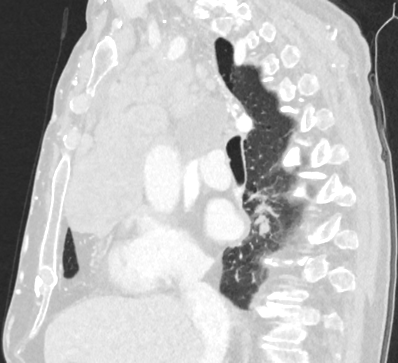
Thoracic CT, sagittal reformatted image, lung window.
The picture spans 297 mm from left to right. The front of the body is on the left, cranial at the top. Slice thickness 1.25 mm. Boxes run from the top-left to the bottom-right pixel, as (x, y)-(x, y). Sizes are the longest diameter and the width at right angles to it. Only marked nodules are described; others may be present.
- Findings: This plane shows a lobulated or irregular solid nodule of about 1.3 x 0.9 cm in the lung.
- Appearance: It is dense throughout, with no ground-glass part.
- Position: (257, 216)-(268, 232).
- Impression: 1.3 cm solid nodule in the lung.